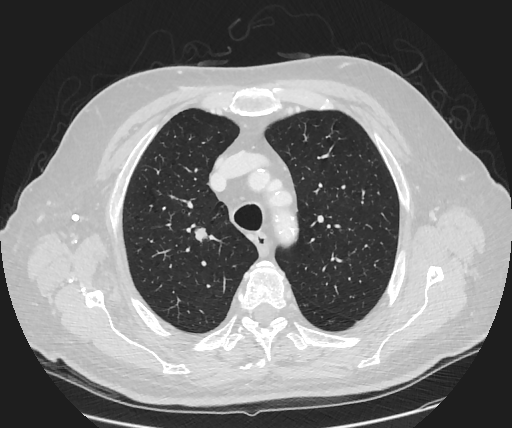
CT of the lungs with intravenous contrast, transverse slice at the level of the upper lung zones, lung window (level -450, width 1500 HU).
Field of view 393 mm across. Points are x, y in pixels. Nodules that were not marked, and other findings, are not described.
FINDINGS: A solid nodule is seen in the upper zone of the right lung, surrounded by aerated lung; it measures about 12 x 11 mm on this slice. It lies at (201, 233).